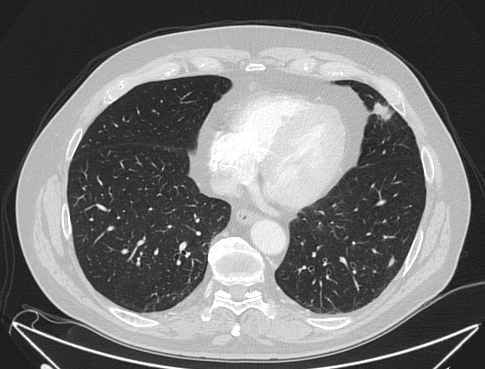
CT of the chest with intravenous contrast, whole-chest slice followed by magnified views.
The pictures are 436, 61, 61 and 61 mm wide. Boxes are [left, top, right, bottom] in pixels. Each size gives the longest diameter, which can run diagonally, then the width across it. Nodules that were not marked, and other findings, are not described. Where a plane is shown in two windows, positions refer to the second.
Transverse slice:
A nodule is seen in the left lower lobe, posteriorly, peripheral; it measures about 1.2 x 0.5 cm on this slice. Its bounding box is [388, 256, 395, 267].
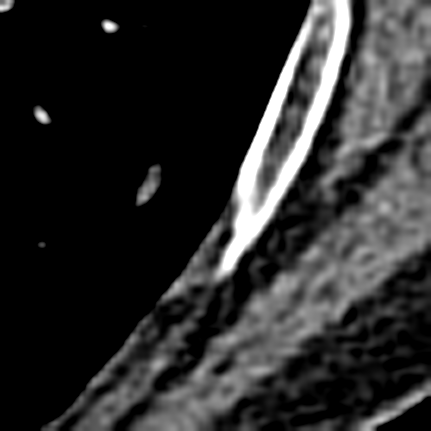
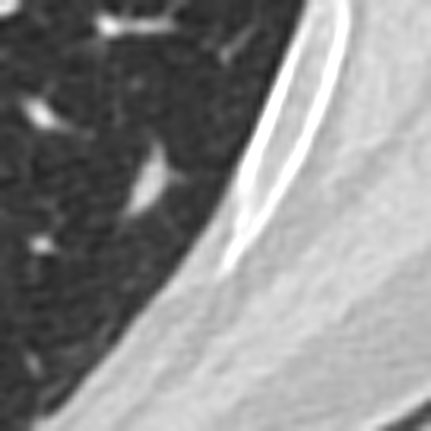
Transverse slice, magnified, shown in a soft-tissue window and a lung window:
This slice shows a nodule of about 1.2 x 0.5 cm in the left lower lobe, close to the pleura. Location on the image: [127, 146, 176, 221].
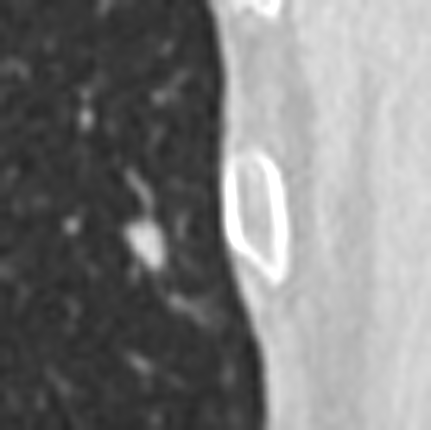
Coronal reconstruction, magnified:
Oval nodule in the left lower lobe, about 0.8 x 0.5 cm. Location on the image: [129, 219, 174, 267].
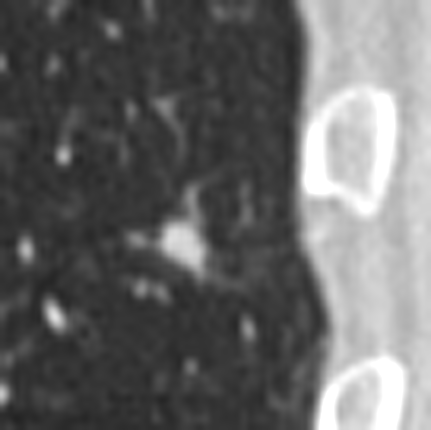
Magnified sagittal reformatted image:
This plane shows a nodule of about 0.8 x 0.7 cm in the left lower lobe. Location on the image: [162, 219, 215, 267].
Impression: Nodule in the left lower lobe. It is 1.2 x 0.5 cm at its widest and spans 7 mm craniocaudally.